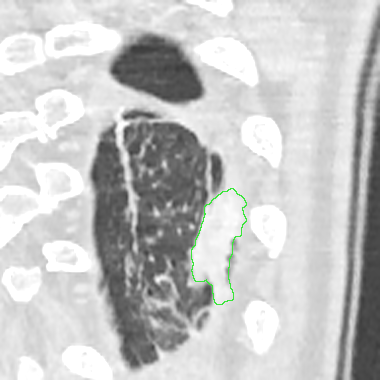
Chest CT, enlarged coronal reformatted image, lung window settings.
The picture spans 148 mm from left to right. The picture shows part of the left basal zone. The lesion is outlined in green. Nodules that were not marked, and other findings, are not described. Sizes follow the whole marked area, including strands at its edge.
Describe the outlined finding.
This plane shows an irregular solid lesion of about 4.4 x 1.8 cm in the basal zone of the left lung.